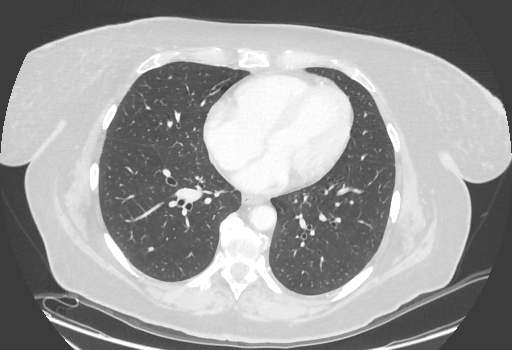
CT of the chest, transverse slice, lung window.
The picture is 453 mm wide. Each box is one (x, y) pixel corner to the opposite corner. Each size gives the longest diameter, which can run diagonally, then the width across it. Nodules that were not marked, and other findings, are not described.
There is a nodule in the right lung, posterior, away from the chest wall, measuring about 0.6 x 0.5 cm. Its bounding box is (148, 247) to (154, 253).